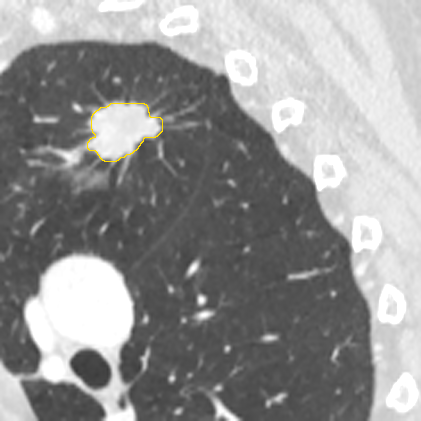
Thoracic CT, magnified sagittal reformatted image, lung window settings.
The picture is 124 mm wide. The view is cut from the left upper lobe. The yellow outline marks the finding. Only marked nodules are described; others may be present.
A solid lung nodule is seen in the left upper lobe; it measures about 23 by 16 mm on this plane.